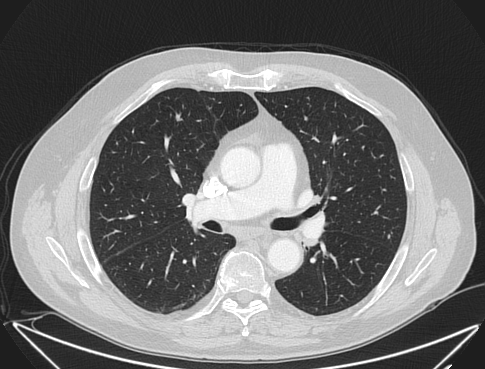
Thoracic CT, axial slice through the mid lungs, lung window.
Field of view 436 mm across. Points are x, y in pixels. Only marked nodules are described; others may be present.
There is a pulmonary nodule in the left mid zone, subpleural, measuring about 5 mm. It lies about 9 mm from the chest wall pleura. It lies at (389, 236).